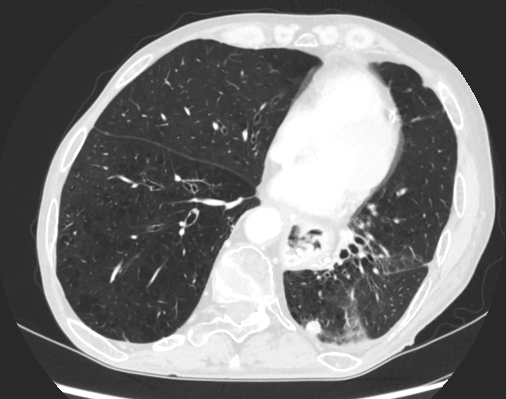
Thoracic CT, contrast-enhanced, axial image, lung window (level -550, width 1400 HU).
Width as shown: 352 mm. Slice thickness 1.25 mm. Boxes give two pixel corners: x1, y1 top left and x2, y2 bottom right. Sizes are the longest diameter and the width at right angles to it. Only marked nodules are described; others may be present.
Description: There is a solid pulmonary nodule in the left lung, posterior, measuring about 1.3 x 1.2 cm. It lies within x1=306 y1=319 x2=323 y2=337.